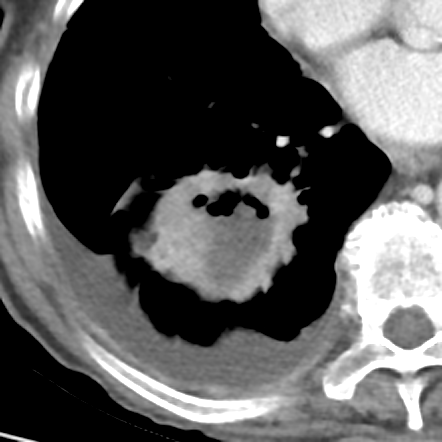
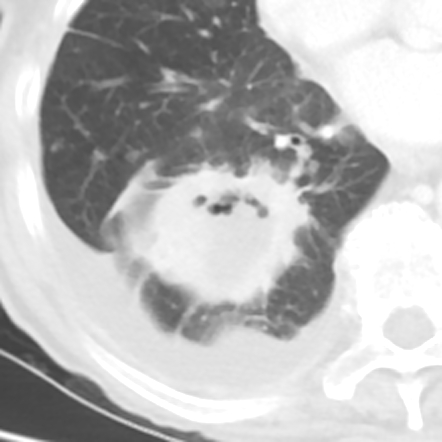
CT of the chest, targeted transverse slice, shown in a soft-tissue window and a lung window.
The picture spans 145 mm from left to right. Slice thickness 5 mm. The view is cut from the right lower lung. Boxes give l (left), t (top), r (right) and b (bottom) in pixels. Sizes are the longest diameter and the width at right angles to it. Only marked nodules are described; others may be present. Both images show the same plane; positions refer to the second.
Findings: This slice shows three pulmonary lesions. (1) Nodule, 5 mm, in the right lung, within l=127, t=151, r=140, b=162. (2) Nodule, 5 mm, in the right lung, surrounded by aerated lung, within l=188, t=127, r=203, b=141. (3) 71 by 52 mm solid mass in the right lower zone, against the costal pleura, within l=123, t=145, r=318, b=310.
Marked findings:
Three pulmonary lesions, the largest 71 mm on this slice.